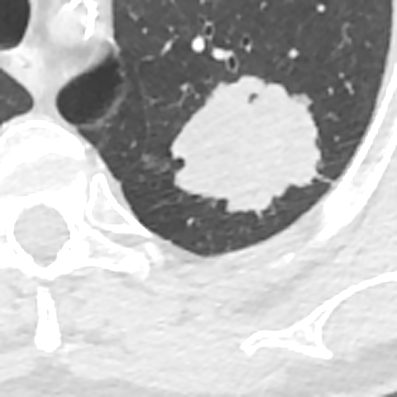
Chest CT, targeted axial slice, lung window settings.
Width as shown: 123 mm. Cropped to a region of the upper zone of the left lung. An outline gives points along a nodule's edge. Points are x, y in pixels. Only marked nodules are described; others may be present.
A solid mass is seen in the upper zone of the left lung, close to the pleura; it measures about 46 by 40 mm on this slice. Outline: 242,78 220,85 172,150 187,160 177,176 180,186 225,196 231,209 261,209 289,181 300,184 315,173 315,127 305,105 290,100 279,86.